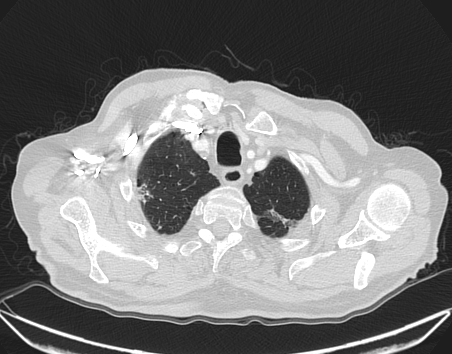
CT of the lungs with intravenous contrast, five axial slices from top to bottom, lung window settings.
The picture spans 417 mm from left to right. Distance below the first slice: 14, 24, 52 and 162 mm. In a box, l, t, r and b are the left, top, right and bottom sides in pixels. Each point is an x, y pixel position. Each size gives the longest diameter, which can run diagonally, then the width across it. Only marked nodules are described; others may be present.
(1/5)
There is a solid nodule in the apical zone of the right lung, measuring about 1.3 x 0.5 cm. Location on the image: (140, 192).
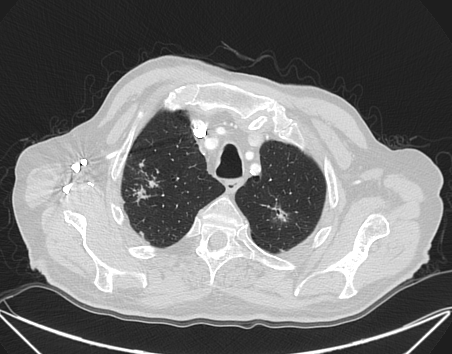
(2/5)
This slice shows three pulmonary nodules. (1) 0.6 x 0.5 cm nodule in the right upper zone, at (141, 165). (2) 1.3 x 0.8 cm solid nodule in the right apical zone, within l=137, t=188, r=146, b=200. (3) 0.8 x 0.7 cm solid nodule in the right apical zone, within l=148, t=180, r=155, b=188.
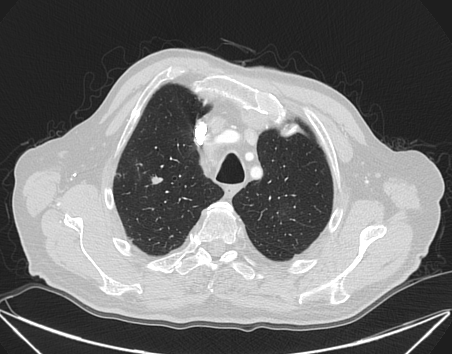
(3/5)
Solid nodule in the apical zone of the right lung, about 0.7 x 0.6 cm. Position: l=153, t=177, r=160, b=183.
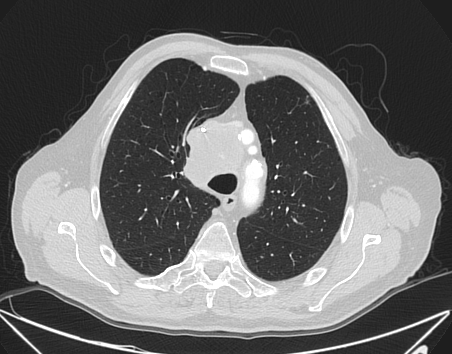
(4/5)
A nodule is seen in the upper zone of the left lung; it measures about 0.3 x 0.2 cm on this slice. It is larger on the slices above. Position: (328, 145).
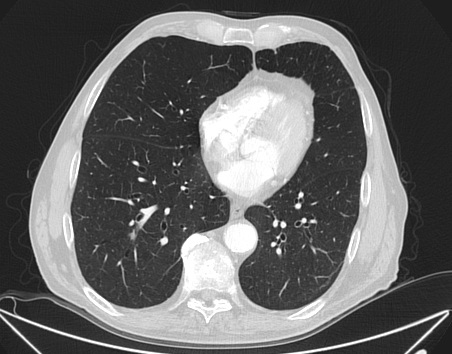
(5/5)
There is a solid nodule in the right lower zone, posterior, measuring about 0.6 x 0.5 cm. It lies at (133, 236).
Summary: Multiple pulmonary nodules in both lungs.